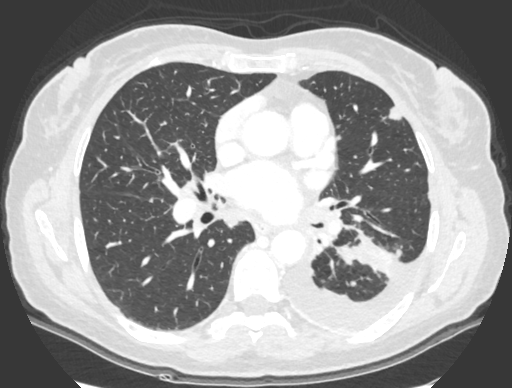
CT of the chest, contrast-enhanced, whole-chest slice followed by magnified views.
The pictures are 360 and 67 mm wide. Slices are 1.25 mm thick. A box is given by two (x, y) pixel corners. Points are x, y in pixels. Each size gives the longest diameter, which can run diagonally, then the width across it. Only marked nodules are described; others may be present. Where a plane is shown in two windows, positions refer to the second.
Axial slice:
This slice shows four pulmonary nodules. (1) Nodule, 4 mm, in the left lung, anteriorly, at (339, 137). (2) Nodule, 5 mm, in the left lung, posteriorly, peripheral, within (350, 281)-(356, 286). (3) Solid nodule, 12 x 10 mm, in the left lung, anterior, against the costal pleura, within (386, 107)-(402, 120). (4) Nodule, 6 mm, in the left lung, posterior, within (396, 249)-(402, 256).
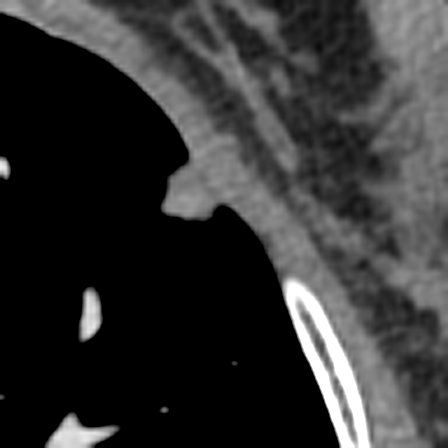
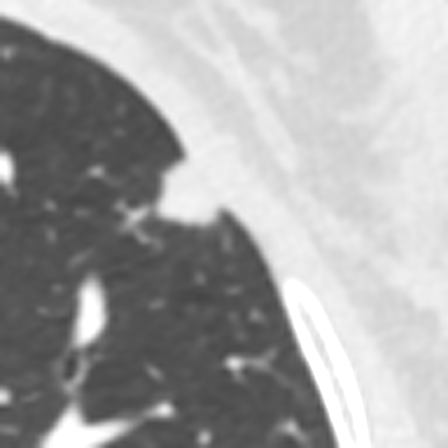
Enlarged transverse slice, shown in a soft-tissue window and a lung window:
A rounded solid nodule is seen in the left lung, against the costal pleura; it measures about 12 x 10 mm on this slice. It is of uniform soft-tissue density and hides the vessels within it. It lies within (147, 163)-(223, 228).
Impression: These slices show multiple nodules in the left lung.